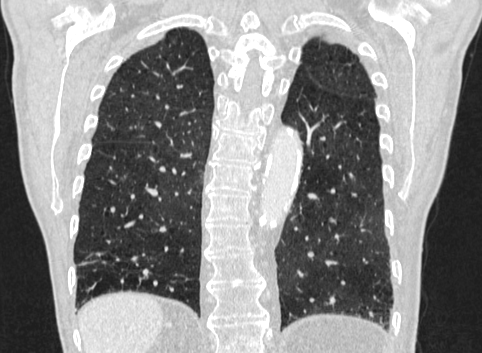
Chest CT, coronal reformat, lung window.
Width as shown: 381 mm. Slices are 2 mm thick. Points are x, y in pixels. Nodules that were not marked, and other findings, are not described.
FINDINGS: There is a pulmonary nodule in the right lung, measuring about 6 mm. It lies at (113, 208).